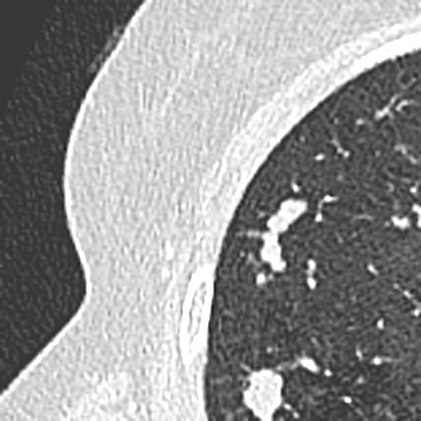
Thoracic CT, targeted axial slice, lung window.
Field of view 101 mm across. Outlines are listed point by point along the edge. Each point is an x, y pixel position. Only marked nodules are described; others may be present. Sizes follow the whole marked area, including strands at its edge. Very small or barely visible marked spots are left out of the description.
On this image: At least two nodules are seen on this slice. (1) Irregular nodule or cluster of touching nodules, 1.9 x 0.8 cm, close to the pleura, outline 303,200 287,200 262,236 264,247 259,257 276,274 284,274 288,267 280,236 306,212. (2) 0.7 x 0.6 cm nodule, outline 392,219 400,231 412,227 411,219.
Impression: Multiple pulmonary nodules, up to 1.9 cm here.